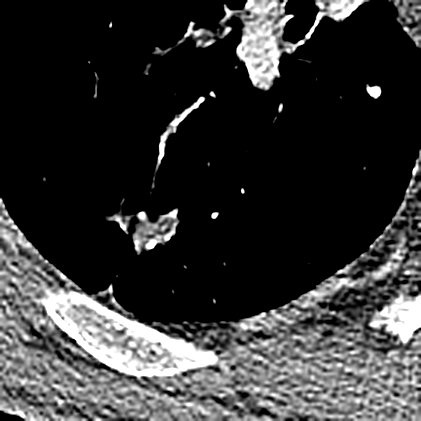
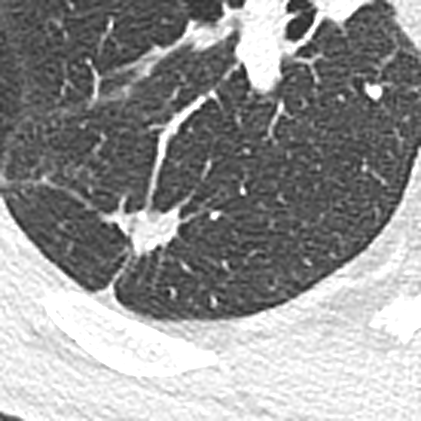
CT of the chest, enlarged axial image, mediastinal window, then lung window.
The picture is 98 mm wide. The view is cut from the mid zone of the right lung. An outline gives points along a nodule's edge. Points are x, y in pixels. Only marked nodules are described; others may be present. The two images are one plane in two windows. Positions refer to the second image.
On this image: This slice shows a solid pulmonary nodule of about 1.9 x 1.2 cm in the right mid zone. It is of uniform soft-tissue density and hides the vessels within it. Its edge follows 182,209 178,205 169,210 133,214 117,211 104,214 101,221 111,225 134,248 138,258 145,258 172,246 179,236.
Summary: Mid zone of the right lung: solid pulmonary nodule, 1.9 cm.